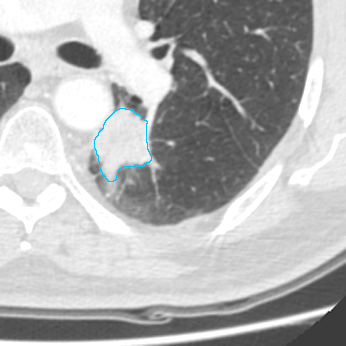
Chest CT, axial image, magnified, lung window (level -600, width 1600 HU).
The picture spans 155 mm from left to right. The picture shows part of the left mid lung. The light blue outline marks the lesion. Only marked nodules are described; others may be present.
- Findings: This slice shows a solid lung mass of about 3.2 x 2.6 cm in the left mid zone, against the mediastinum or hilum.
- Impression: 3.2 cm solid lung mass in the left mid zone.